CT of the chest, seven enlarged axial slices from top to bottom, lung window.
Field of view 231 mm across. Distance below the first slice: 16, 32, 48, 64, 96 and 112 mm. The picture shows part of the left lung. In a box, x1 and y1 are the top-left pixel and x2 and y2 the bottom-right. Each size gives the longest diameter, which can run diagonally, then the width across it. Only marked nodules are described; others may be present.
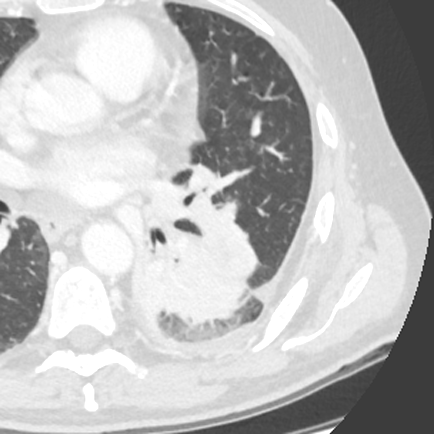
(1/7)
There is a solid mass in the left lung, measuring about 77 by 52 mm. It is larger on the slices below. Position: x1=143 y1=195 x2=255 y2=330.
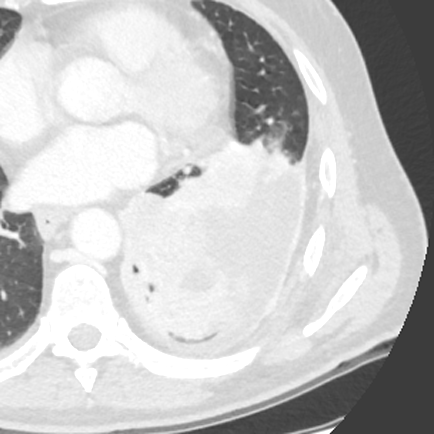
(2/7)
Solid mass in the left lung, in contact with the chest wall pleura, about 123 by 97 mm. Its bounding box is x1=120 y1=139 x2=303 y2=339.
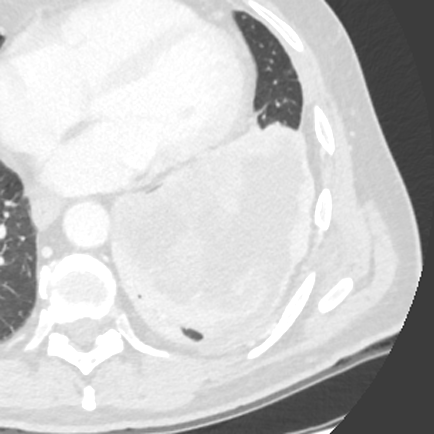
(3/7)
There is a solid mass in the left lung, abutting the pleura, measuring about 130 by 103 mm. It is dense throughout, with no ground-glass part. It lies within x1=111 y1=127 x2=309 y2=353.
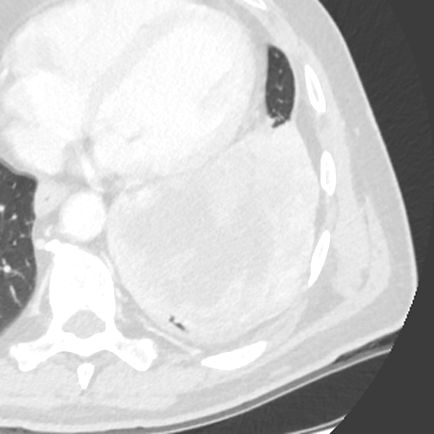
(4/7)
There is a solid mass in the left lung, against the costal pleura, measuring about 131 by 108 mm. Location on the image: x1=107 y1=120 x2=319 y2=344.
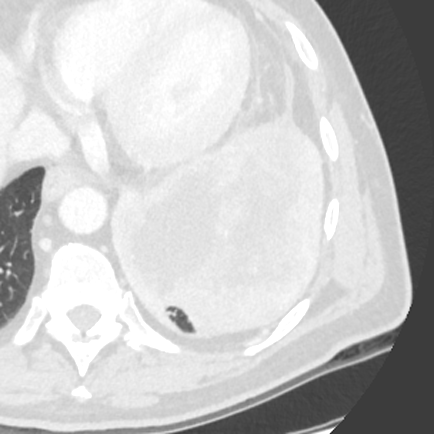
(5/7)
This slice shows a solid mass of about 154 by 112 mm in the left lung, abutting the pleura. Location on the image: x1=114 y1=65 x2=323 y2=337.
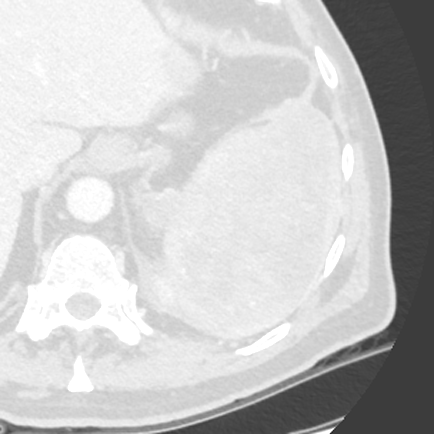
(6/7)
A solid mass is seen in the left lung, abutting the pleura; it measures about 135 by 101 mm on this slice. Position: x1=138 y1=100 x2=337 y2=336.
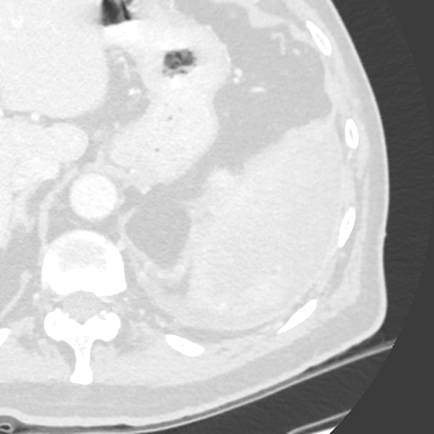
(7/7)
There is a solid mass in the left lung, measuring about 125 by 65 mm. Location on the image: x1=188 y1=120 x2=340 y2=322.
IMPRESSION: Solid mass in the left lung, up to 154 mm on these images.